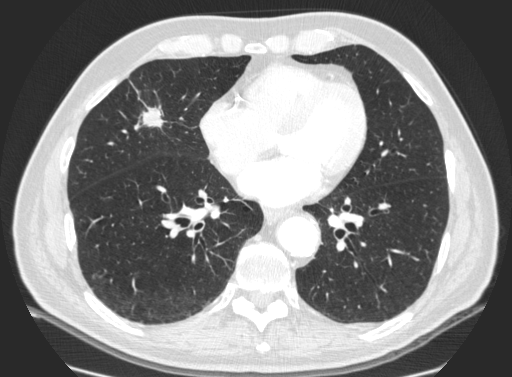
CT of the chest, transverse slice, lung window settings.
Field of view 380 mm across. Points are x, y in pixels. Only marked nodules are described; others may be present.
Solid nodule in the right lung, anteriorly, about 15 x 14 mm. Location on the image: (152, 119).